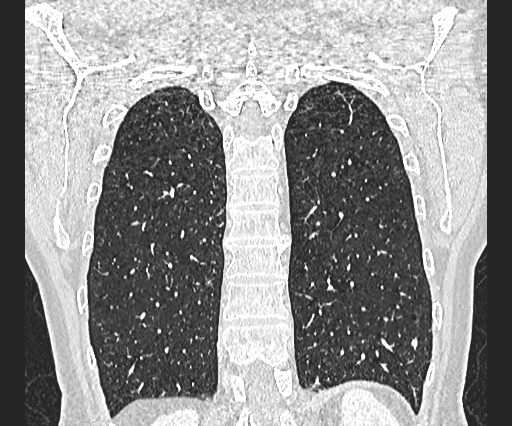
Chest CT, coronal reconstruction, lung window settings.
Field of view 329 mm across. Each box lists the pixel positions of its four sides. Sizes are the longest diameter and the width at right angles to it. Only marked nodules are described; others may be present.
Findings: A solid nodule is seen in the left lower lobe; it measures about 5 mm on this plane. It is dense throughout, with no ground-glass part. Its bounding box is left=411, top=340, right=418, bottom=347.